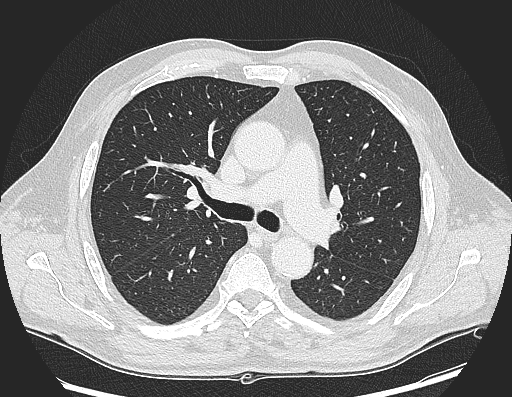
Thoracic CT with intravenous contrast, series of four axial images, cranial to caudal, lung window.
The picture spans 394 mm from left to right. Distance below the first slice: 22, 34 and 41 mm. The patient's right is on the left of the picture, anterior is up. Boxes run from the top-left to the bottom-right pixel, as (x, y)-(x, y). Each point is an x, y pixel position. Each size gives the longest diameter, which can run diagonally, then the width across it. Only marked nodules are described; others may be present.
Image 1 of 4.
No nodule is recorded at this level.
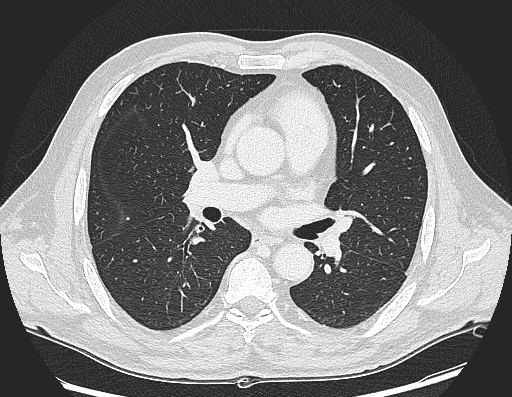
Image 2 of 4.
Pulmonary nodule in the right lung, surrounded by aerated lung, about 3 mm. Position: (128, 219).
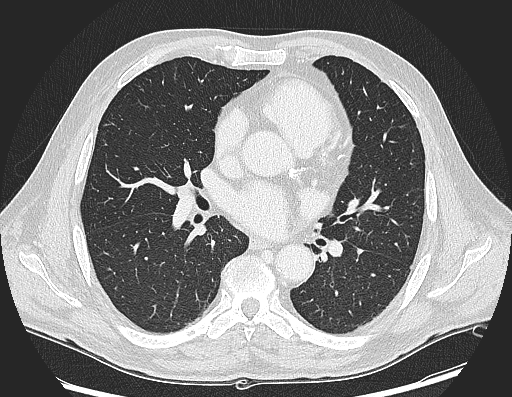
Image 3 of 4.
This slice shows a solid pulmonary nodule of about 7 by 5 mm in the mid zone of the left lung, surrounded by aerated lung. Location on the image: (357, 249)-(365, 256).
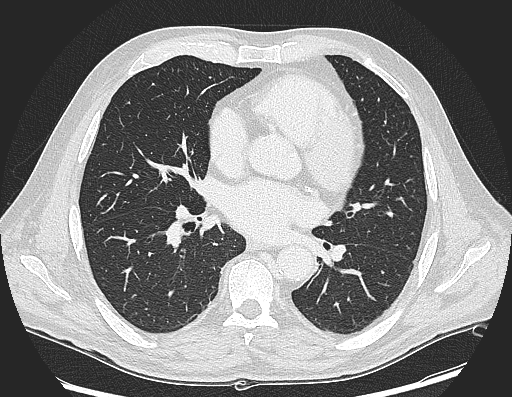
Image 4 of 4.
No nodule is recorded at this level.
Conclusion: These slices show two nodules, one in each lung.